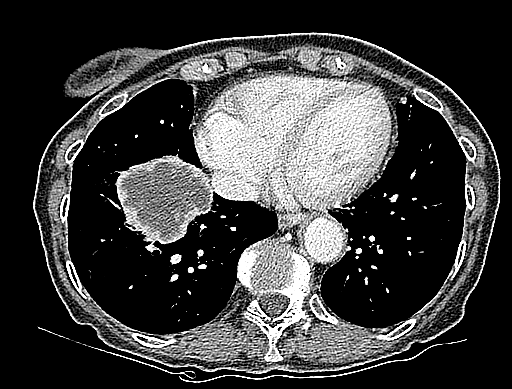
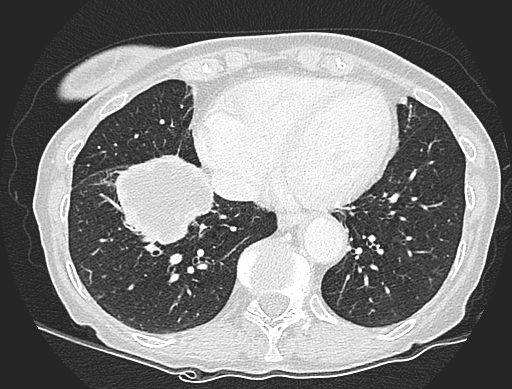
CT of the lungs, axial image through the lower lungs, mediastinal window, then lung window.
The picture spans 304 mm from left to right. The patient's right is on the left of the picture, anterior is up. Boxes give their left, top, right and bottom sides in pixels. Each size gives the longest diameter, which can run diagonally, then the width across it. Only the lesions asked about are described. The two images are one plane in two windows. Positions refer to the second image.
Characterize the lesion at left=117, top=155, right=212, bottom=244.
Solid mass in the right lower zone, about 58 by 54 mm. On the soft-tissue window it remains visible, about 50 HU.